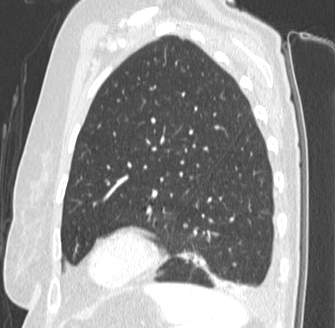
CT of the chest, contrast-enhanced, sagittal reformatted image, lung window (level -600, width 1500 HU).
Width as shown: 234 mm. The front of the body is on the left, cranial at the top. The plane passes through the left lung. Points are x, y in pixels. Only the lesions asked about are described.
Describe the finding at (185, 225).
Lung nodule in the left lower lung, about 4 mm.